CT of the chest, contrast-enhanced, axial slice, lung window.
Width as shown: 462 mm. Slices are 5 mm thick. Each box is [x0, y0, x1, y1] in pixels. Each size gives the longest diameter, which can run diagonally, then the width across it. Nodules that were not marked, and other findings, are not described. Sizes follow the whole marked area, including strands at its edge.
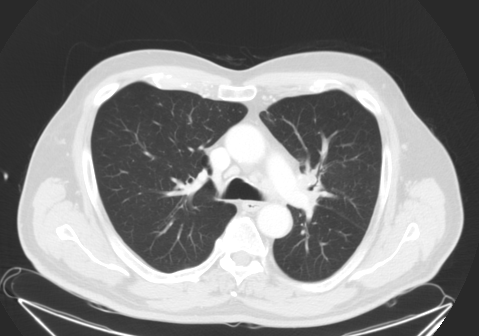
- Findings: This slice shows a solid lung mass of about 4.6 x 2.3 cm in the left upper lobe.
- Position: [298, 164, 322, 211].